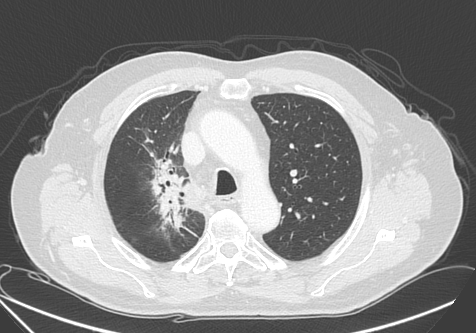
Thoracic CT with intravenous contrast, axial slice through the upper lungs, lung window.
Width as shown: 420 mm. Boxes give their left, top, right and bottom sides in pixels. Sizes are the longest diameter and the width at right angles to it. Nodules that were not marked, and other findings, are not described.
- Findings: There is a solid nodule in the right upper lobe, abutting the mediastinal or hilar structures, measuring about 27 x 14 mm.
- Appearance: It is dense throughout, with no ground-glass part.
- Position: left=184, top=184, right=200, bottom=211.